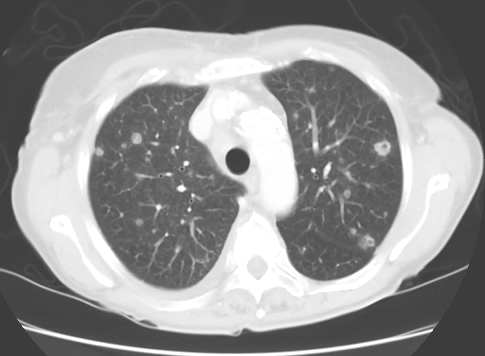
CT of the lungs, contrast-enhanced, transverse slice, lung window settings.
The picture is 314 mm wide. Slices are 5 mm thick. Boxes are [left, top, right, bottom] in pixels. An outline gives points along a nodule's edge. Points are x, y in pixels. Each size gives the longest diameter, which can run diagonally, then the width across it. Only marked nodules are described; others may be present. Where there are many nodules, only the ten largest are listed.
Findings: Numerous pulmonary nodules are seen on this slice. (1) Nodule, 0.8 x 0.7 cm, in the right upper zone, abutting the pleura, within [94, 145, 104, 156]. (2) Nodule, 0.9 x 0.8 cm, in the upper zone of the right lung, anteriorly, away from the chest wall, within [131, 132, 142, 143]. (3) 0.6 x 0.5 cm nodule in the upper zone of the right lung, within [136, 218, 143, 226]. (4) Cluster of touching nodules or irregular nodule, 0.5 x 0.3 cm, in the upper zone of the right lung, surrounded by aerated lung, at (147, 160). (5) 0.5 x 0.4 cm nodule in the left upper lung, anteriorly, peripheral, within [328, 66, 334, 73]. (6) 0.5 x 0.4 cm nodule in the upper zone of the left lung, away from the chest wall, within [338, 157, 344, 163]. (7) Nodule, 0.5 x 0.5 cm, in the left upper lung, away from the chest wall, within [343, 190, 349, 197]. (8) Nodule, 0.5 x 0.4 cm, in the left upper zone, posterior, surrounded by aerated lung, at (354, 230). (9) Nodule, 1.3 x 1.1 cm, in the upper zone of the left lung, posterior, subpleural, outline 357,235 356,242 362,248 366,249 374,244 374,239 370,234. (10) Nodule, 1.1 x 1.0 cm, in the upper zone of the left lung, peripheral, outline 377,143 375,146 375,150 380,155 385,156 390,148 389,143.
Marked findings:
Multiple pulmonary nodules in both lungs, up to 1.3 cm here.